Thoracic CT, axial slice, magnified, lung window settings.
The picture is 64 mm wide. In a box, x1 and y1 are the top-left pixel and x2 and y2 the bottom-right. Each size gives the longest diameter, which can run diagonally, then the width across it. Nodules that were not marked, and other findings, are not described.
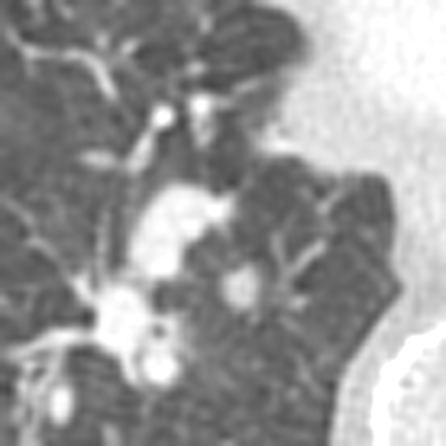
On this image: A solid nodule is seen in the lung; it measures about 0.7 x 0.7 cm on this slice. Its bounding box is x1=226 y1=267 x2=270 y2=315.